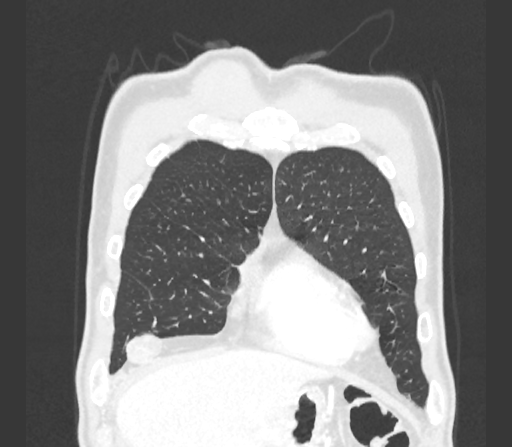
Thoracic CT, coronal reformat, lung window settings.
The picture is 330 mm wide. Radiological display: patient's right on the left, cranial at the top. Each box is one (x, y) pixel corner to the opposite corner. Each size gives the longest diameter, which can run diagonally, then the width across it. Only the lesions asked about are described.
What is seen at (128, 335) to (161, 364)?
Solid lung nodule in the basal zone of the right lung, about 2.5 x 1.8 cm.